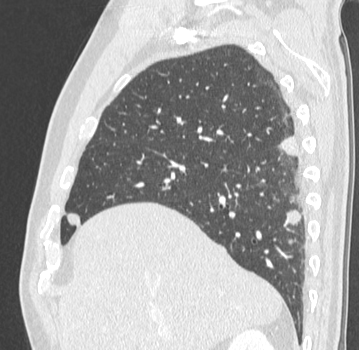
CT of the lungs with intravenous contrast, sagittal reformat, lung window (level -600, width 1600 HU).
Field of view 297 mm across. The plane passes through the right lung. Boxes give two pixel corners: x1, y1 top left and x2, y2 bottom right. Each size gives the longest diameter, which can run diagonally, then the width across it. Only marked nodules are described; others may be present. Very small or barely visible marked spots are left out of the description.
FINDINGS: This plane shows at least three nodules. (1) 14 x 12 mm solid nodule in the lower zone of the right lung, anteriorly, within x1=67 y1=213 x2=81 y2=224. (2) 17 x 16 mm solid nodule in the mid zone of the right lung, posteriorly, within x1=280 y1=137 x2=298 y2=155. (3) 15 x 13 mm solid nodule in the right lower lobe, posteriorly, within x1=285 y1=211 x2=301 y2=223.
Conclusion: Multiple pulmonary nodules, up to 17 mm here.